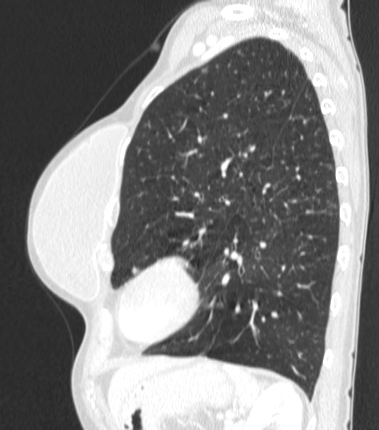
CT of the chest with intravenous contrast, sagittal reformat, lung window.
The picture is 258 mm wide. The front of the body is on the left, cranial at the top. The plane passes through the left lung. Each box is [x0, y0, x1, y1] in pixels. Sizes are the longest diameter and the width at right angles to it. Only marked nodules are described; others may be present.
{"findings": "Nodule in the left lung, anterior, about 0.6 x 0.5 cm.", "position": "[132, 266, 138, 273].", "impression": "Left lung: nodule, 0.5 cm in average diameter."}